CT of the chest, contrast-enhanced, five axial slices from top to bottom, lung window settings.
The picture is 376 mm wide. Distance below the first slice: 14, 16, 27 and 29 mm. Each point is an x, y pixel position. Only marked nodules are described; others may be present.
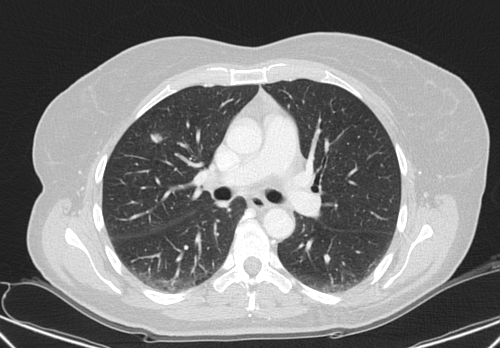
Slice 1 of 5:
A solid nodule is seen in the mid zone of the right lung, anteriorly; it measures about 10 x 8 mm on this slice. This slice passes near its upper edge. Position: (156, 138).
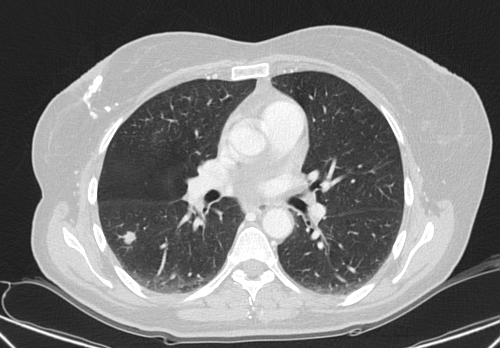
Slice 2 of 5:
This slice shows a solid nodule of about 10 x 10 mm in the mid zone of the right lung, posterior, close to the pleura. It lies at (130, 237).
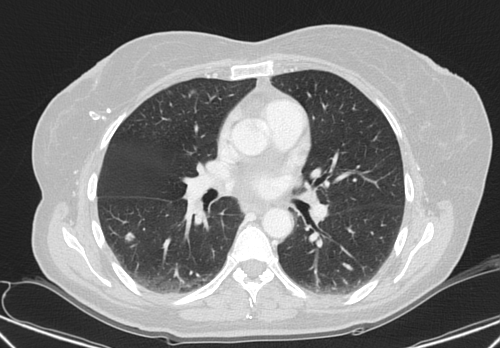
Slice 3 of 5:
A solid nodule is seen in the mid zone of the right lung, posteriorly; it measures about 8 x 6 mm on this slice. This slice passes near its lower edge. It lies at (129, 236).
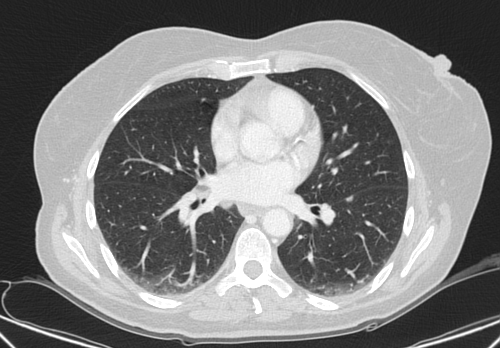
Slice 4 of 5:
A nodule is seen in the left lung; it measures about 6 x 4 mm on this slice. This slice passes near its upper edge. Position: (351, 199).
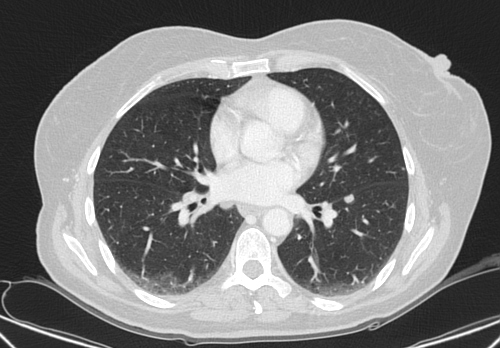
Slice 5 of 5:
An ovoid nodule is seen in the left lung, away from the chest wall; it measures about 9 x 7 mm on this slice. It lies at (348, 199).
Conclusion: These slices show multiple nodules in both lungs.